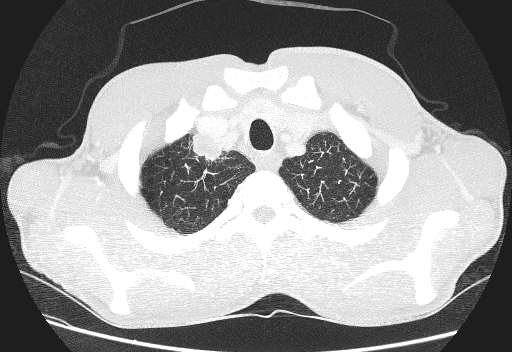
Chest CT with intravenous contrast, 9 mm axial MIP, lung window.
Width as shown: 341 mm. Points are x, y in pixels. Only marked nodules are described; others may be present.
This projection shows a solid nodule of about 2.3 x 2.2 cm in the right upper lobe, anteriorly. It lies at (206, 145).